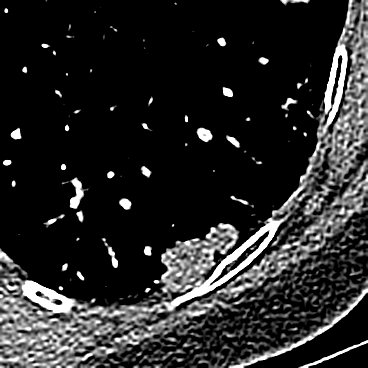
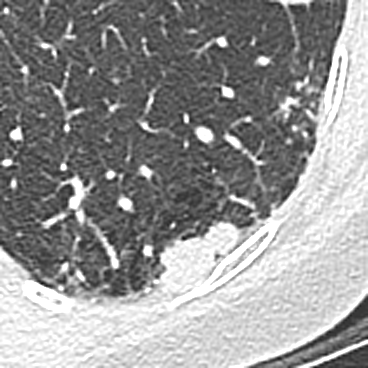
CT of the chest, one nodule in several planes.
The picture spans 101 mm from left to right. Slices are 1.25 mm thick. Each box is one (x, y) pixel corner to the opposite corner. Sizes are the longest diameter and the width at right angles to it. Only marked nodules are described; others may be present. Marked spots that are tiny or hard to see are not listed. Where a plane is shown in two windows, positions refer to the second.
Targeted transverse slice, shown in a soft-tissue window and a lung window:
There is a solid nodule in the lung, in contact with the chest wall pleura, measuring about 28 by 14 mm. It is of soft-tissue attenuation, about 60 HU. Position: (156, 224) to (240, 292).
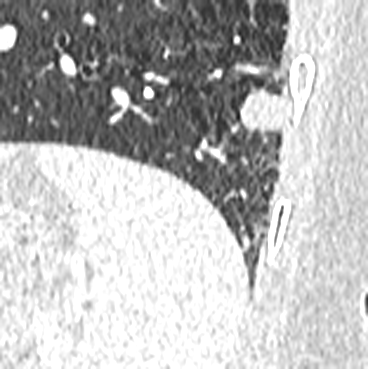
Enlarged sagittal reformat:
This plane shows a solid nodule of about 14 by 13 mm in the lung. Location on the image: (241, 91) to (289, 132).
Conclusion: Solid nodule in the lung. It has a volume of about 2 mL and a craniocaudal extent of 13 mm.